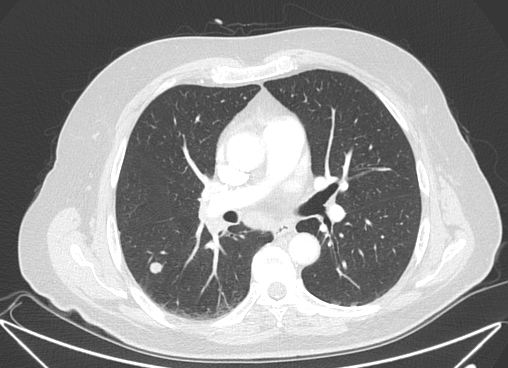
Chest CT, contrast-enhanced, transverse slice, lung window (level -600, width 1500 HU).
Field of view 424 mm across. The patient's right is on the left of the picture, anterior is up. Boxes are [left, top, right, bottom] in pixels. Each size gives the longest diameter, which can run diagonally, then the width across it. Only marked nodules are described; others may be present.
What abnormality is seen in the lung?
There is a rounded solid nodule in the right mid zone, posterior, measuring about 10 x 9 mm.
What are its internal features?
It is of uniform soft-tissue density and hides the vessels within it.
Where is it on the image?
Position: [151, 263, 161, 273].